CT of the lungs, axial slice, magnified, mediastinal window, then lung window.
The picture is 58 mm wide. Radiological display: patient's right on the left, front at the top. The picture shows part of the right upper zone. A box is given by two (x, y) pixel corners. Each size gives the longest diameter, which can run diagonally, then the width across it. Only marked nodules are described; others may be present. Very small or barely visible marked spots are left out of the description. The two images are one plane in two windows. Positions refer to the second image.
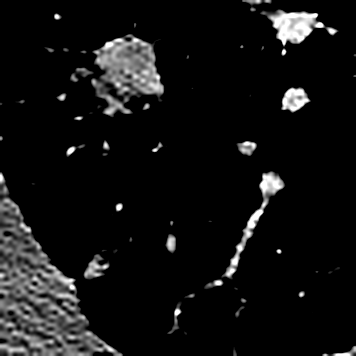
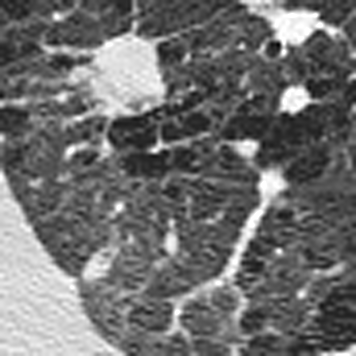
Findings: There is a lesion in the right upper lung, measuring about 0.4 x 0.2 cm. Its bounding box is (99, 141)-(111, 163).
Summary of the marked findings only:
Lesion in the right upper zone, 0.4 cm.